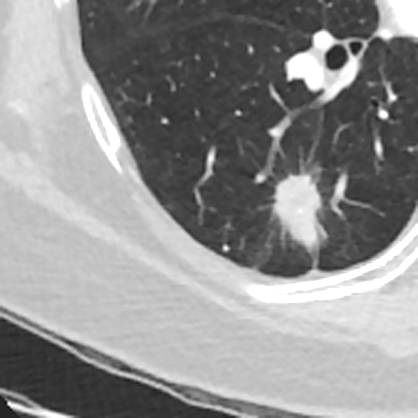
Thoracic CT, transverse slice, magnified, lung window (level -500, width 1500 HU).
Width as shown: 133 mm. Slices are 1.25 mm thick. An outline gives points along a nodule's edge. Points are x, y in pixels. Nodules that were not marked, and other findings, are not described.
This slice shows a solid nodule of about 23 x 15 mm in the lung, peripheral. It is of uniform soft-tissue density and hides the vessels within it. Its edge follows (291, 178) (281, 183) (277, 189) (277, 213) (303, 244) (313, 246) (317, 237) (313, 221) (321, 198) (310, 176).